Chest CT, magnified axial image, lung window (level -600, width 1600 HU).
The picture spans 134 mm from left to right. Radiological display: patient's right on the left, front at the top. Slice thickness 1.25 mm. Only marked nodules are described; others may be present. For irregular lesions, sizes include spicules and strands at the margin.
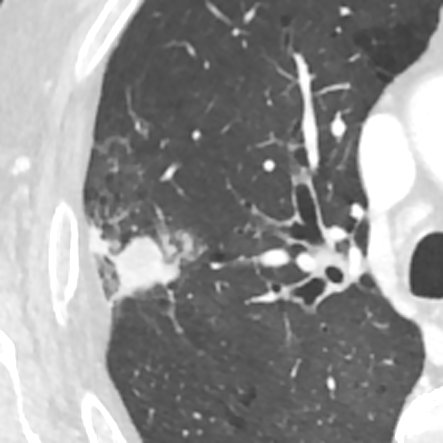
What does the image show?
There is a solid mass in the lung, measuring about 36 x 27 mm. It is larger on the slices above.